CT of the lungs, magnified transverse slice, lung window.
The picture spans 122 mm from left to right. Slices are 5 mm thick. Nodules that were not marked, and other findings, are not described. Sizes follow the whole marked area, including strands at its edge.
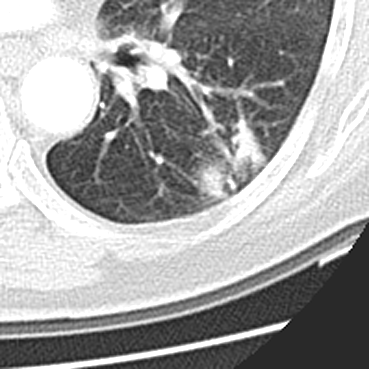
Description: This slice shows a solid mass of about 2.6 x 1.7 cm in the lung.